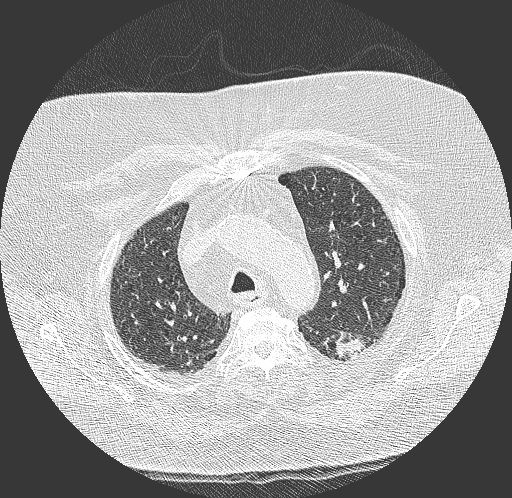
Chest CT, series of six axial images, cranial to caudal, lung window settings.
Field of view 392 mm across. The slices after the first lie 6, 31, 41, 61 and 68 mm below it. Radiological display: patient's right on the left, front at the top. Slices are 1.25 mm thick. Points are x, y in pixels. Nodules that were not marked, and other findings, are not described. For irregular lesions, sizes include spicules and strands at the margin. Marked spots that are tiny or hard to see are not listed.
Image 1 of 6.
This slice shows a solid mass of about 2.3 x 1.6 cm in the upper zone of the left lung, posteriorly. It is larger on the slices below. It lies at (353, 348).
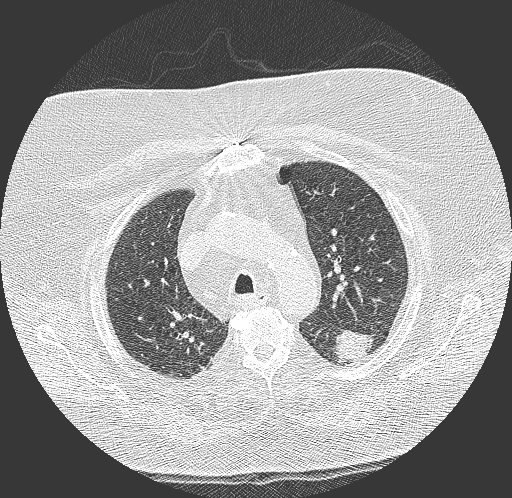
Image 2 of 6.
This slice shows a solid mass of about 3.4 x 2.7 cm in the upper zone of the left lung, posterior. Position: (351, 346).
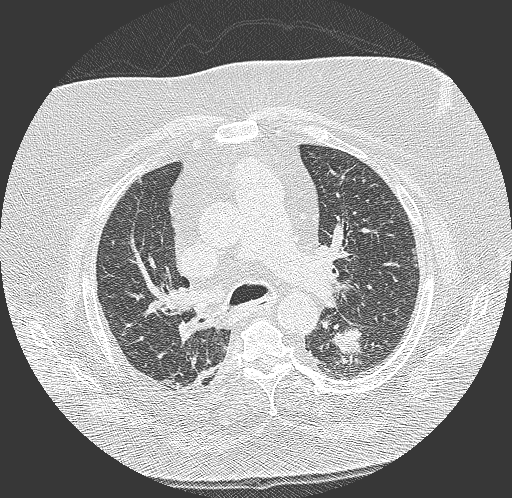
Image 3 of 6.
There is a solid mass in the upper zone of the left lung, posteriorly, measuring about 3.4 x 2.5 cm. Position: (347, 342).
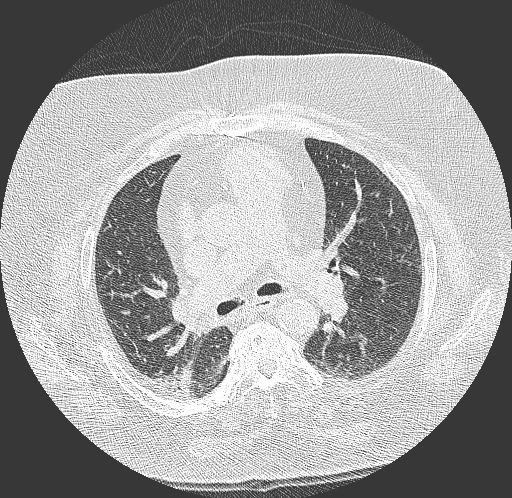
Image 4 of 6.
A subsolid nodule is seen in the left lung, posterior; it measures about 1.4 x 0.9 cm on this slice. It lies at (364, 341).
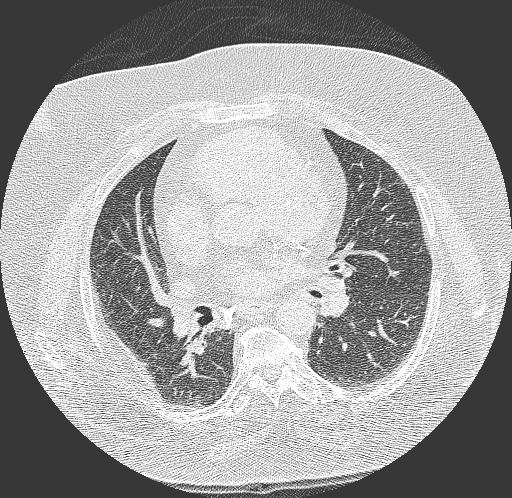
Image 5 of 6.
No nodule is marked on this slice.
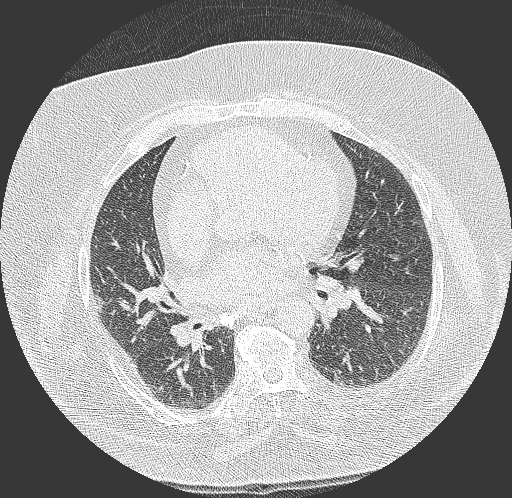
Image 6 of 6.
No nodule is recorded at this level.
Impression: These slices show two lesions in the left lung.